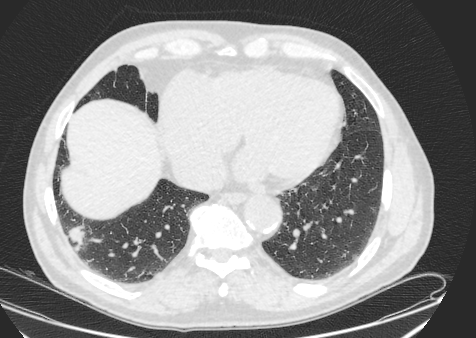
Thoracic CT, non-contrast, transverse slice, lung window (level -550, width 1400 HU).
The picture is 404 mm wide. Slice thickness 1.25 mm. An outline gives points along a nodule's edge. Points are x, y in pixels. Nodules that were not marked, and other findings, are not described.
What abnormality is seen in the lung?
Solid nodule in the right lung, posterior, about 2.6 x 1.5 cm.
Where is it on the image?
Its edge follows 83,223 74,227 68,233 72,243 77,244 74,247 77,253 81,249 85,237 85,231 81,230 85,227.